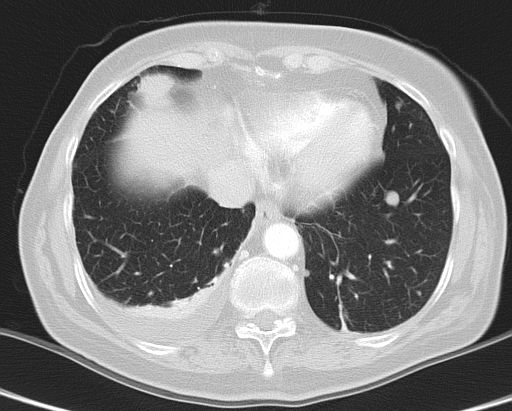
CT of the chest with intravenous contrast, axial slice, lung window.
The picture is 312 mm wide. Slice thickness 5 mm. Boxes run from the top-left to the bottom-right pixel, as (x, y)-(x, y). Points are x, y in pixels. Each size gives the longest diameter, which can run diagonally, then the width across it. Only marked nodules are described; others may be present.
There are three pulmonary nodules on this slice. (1) Pulmonary nodule, 5 mm, in the left basal zone, posterior, at (306, 273). (2) Pulmonary nodule, 10 by 9 mm, in the left lower lung, surrounded by aerated lung, within (385, 190)-(398, 206). (3) 6 by 4 mm pulmonary nodule in the basal zone of the left lung, anteriorly, subpleural, within (396, 101)-(402, 110).